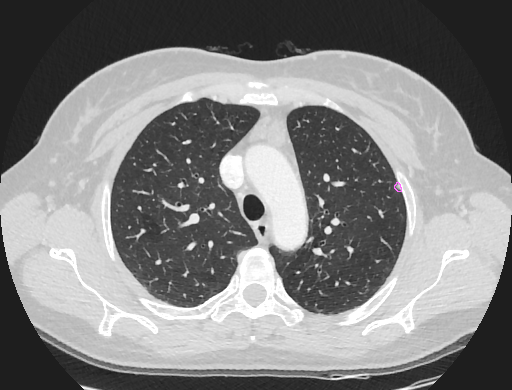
Thoracic CT, axial image, lung window settings.
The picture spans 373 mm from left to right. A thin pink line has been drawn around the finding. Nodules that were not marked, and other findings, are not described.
Description: This slice shows a pulmonary nodule of about 0.6 x 0.4 cm in the left upper lobe, abutting the pleura.
Summary: 0.6 cm pulmonary nodule in the left upper lobe.